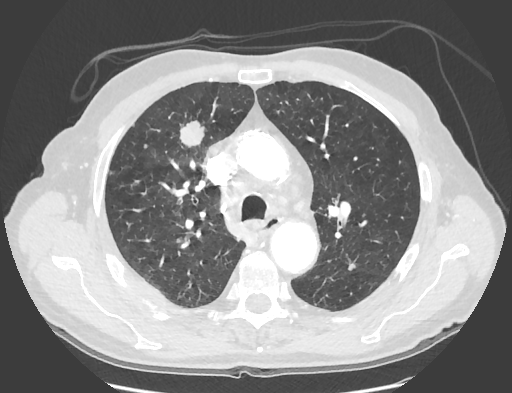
CT of the lungs, contrast-enhanced, whole-chest slice followed by magnified views.
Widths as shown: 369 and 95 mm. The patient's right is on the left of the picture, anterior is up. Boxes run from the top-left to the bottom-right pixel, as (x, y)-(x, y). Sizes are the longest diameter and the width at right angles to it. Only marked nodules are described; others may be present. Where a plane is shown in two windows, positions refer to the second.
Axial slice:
This slice shows a solid lung nodule of about 2.0 x 1.7 cm in the right upper lobe, anterior. Its bounding box is (180, 121)-(202, 145).
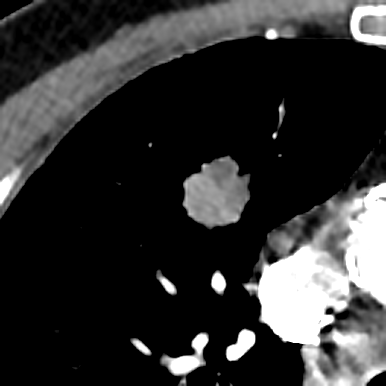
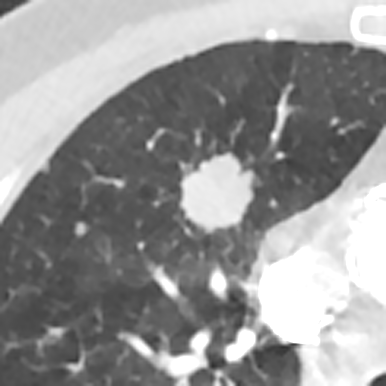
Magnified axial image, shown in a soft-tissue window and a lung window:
Solid lung nodule in the right upper lobe, about 2.0 x 1.7 cm. On the soft-tissue window it remains visible, about 50 HU. Position: (181, 155)-(248, 227).
Impression: Solid lung nodule in the right upper lobe, up to 2.0 cm on these images.